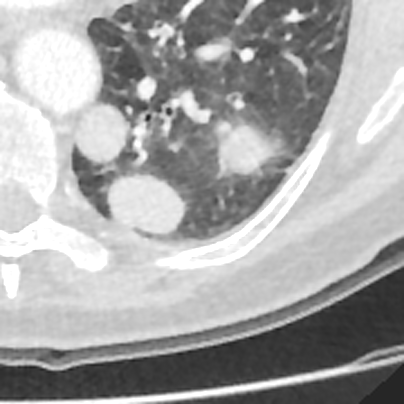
Thoracic CT, six magnified axial slices from top to bottom, lung window settings.
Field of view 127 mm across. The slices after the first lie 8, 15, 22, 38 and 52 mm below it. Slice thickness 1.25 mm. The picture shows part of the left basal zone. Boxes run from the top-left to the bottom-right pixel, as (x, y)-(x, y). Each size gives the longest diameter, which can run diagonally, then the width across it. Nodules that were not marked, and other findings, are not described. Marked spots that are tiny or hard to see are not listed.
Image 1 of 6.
Three nodules are seen on this slice. (1) 20 x 17 mm solid nodule in the left lung, within (76, 103)-(127, 165). (2) Solid nodule, 26 x 18 mm, in the left lung, within (110, 175)-(185, 239). (3) 23 x 19 mm solid nodule in the basal zone of the left lung, within (218, 123)-(284, 176).
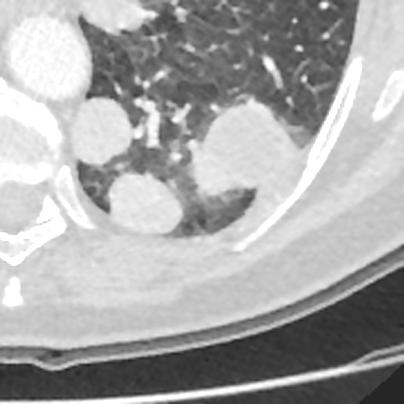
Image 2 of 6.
At least three lesions are seen on this slice. (1) Solid nodule, 24 x 20 mm, in the left lung, within (74, 97)-(131, 165). (2) Solid nodule, 25 x 19 mm, in the left lung, within (108, 173)-(183, 237). (3) 34 x 29 mm solid mass in the left basal zone, within (191, 103)-(295, 196).
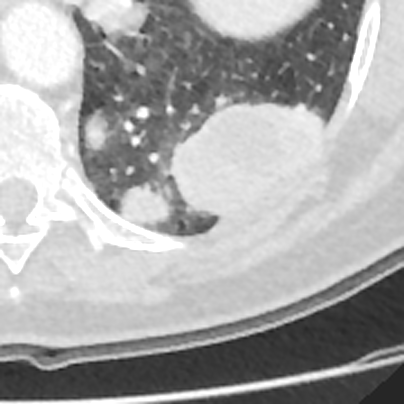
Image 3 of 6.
There are four pulmonary lesions on this slice. (1) Solid nodule, 13 x 8 mm, in the left lung, within (88, 111)-(107, 151). (2) Solid nodule, 12 x 7 mm, in the left lung, within (119, 4)-(147, 37). (3) 17 x 12 mm solid nodule in the left lung, within (119, 186)-(172, 226). (4) Solid mass, 50 x 30 mm, in the basal zone of the left lung, within (171, 103)-(318, 217).
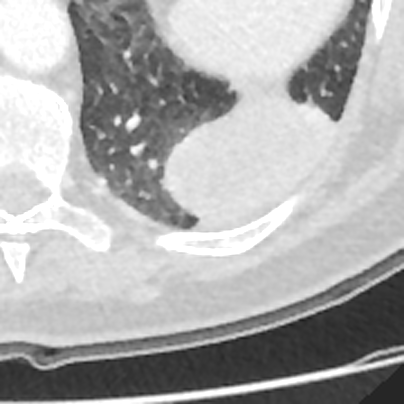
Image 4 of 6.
There is a solid mass in the basal zone of the left lung, measuring about 59 x 35 mm. Its bounding box is (159, 92)-(338, 217).
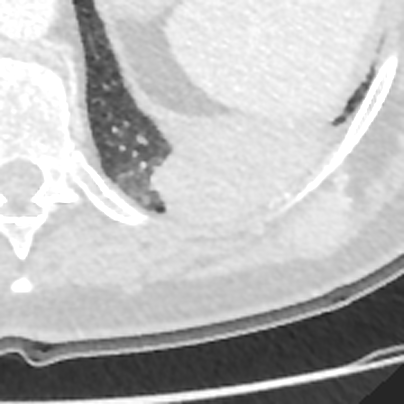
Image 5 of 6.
Solid mass in the left basal zone, about 64 x 36 mm. It is dense throughout, with no ground-glass part. Its bounding box is (150, 119)-(345, 221).
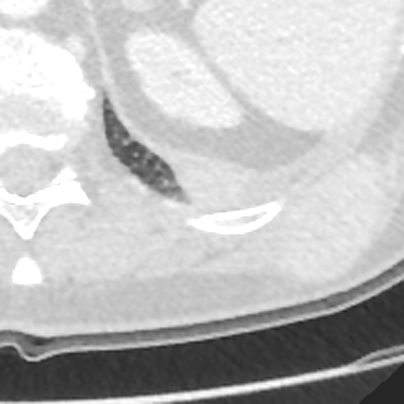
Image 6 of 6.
There is a solid nodule in the basal zone of the left lung, measuring about 24 x 14 mm. Location on the image: (174, 159)-(248, 199).
Conclusion: Multiple pulmonary lesions in the left lung.